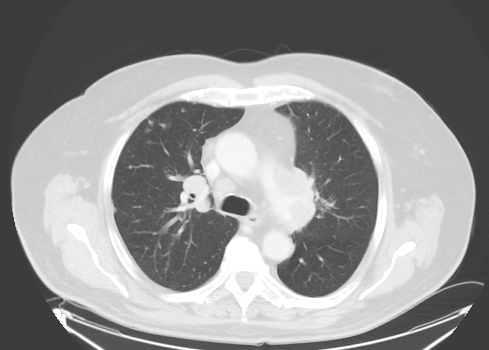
Chest CT, contrast-enhanced, axial slice through the upper lungs, lung window (level -600, width 1600 HU).
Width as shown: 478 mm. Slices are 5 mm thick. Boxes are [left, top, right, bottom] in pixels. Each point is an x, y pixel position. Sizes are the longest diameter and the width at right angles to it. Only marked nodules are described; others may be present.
{"findings": "There are four pulmonary lesions on this slice. (1) 0.6 x 0.4 cm nodule in the upper zone of the right lung, anteriorly, at (148, 131). (2) Nodule, 0.5 x 0.5 cm, in the right upper zone, anteriorly, close to the pleura, at (151, 122). (3) 2.4 x 1.9 cm solid lesion in the right upper zone, against the mediastinum or hilum, within [183, 176, 205, 195]. (4) 6.4 x 3.2 cm solid mass in the upper zone of the left lung, within [281, 168, 316, 232].", "impression": "Four pulmonary lesions in both lungs, the largest 6.4 cm on this slice."}